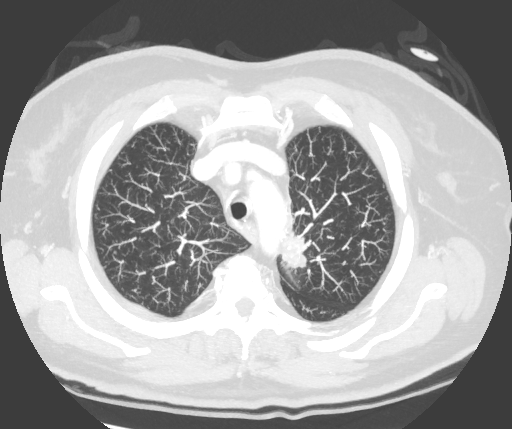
CT of the lungs with intravenous contrast, axial MIP over 10 mm, lung window settings.
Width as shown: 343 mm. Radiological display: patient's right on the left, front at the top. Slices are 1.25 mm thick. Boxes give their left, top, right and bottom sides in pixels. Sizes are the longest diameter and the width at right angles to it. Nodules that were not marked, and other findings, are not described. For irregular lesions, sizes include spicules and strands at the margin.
Solid nodule in the left upper lung, about 26 by 22 mm. Its bounding box is left=276, top=232, right=310, bottom=270.